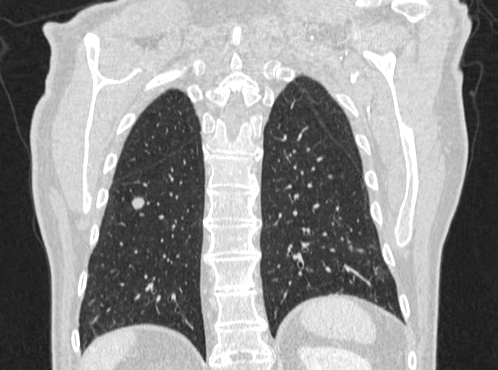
Chest CT with intravenous contrast, coronal reformat, lung window.
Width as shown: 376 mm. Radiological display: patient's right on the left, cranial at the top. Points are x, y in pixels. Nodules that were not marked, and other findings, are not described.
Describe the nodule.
This plane shows a solid nodule of about 11 by 10 mm in the mid zone of the right lung.
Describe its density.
It is of uniform soft-tissue density and hides the vessels within it.
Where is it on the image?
Position: (138, 202).